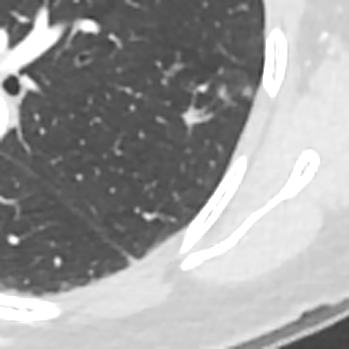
CT of the chest, targeted axial slice, lung window settings.
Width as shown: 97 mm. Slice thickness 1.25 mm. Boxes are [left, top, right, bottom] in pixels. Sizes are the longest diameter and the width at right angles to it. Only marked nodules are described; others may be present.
FINDINGS: A nodule is seen in the lung; it measures about 8 x 6 mm in its largest part on this slice. It is cut in two separate parts on this slice. Position: [183, 106, 211, 127].